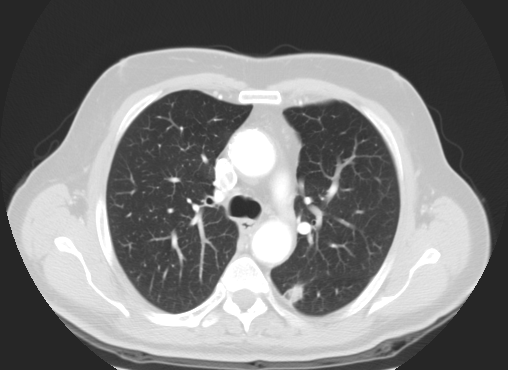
Thoracic CT, axial slice, lung window (level -500, width 1500 HU).
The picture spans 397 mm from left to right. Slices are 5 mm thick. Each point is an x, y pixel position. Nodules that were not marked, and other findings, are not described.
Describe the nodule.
A solid pulmonary nodule is seen in the left lung, posteriorly; it measures about 15 by 13 mm on this slice.
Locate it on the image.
It lies at (295, 294).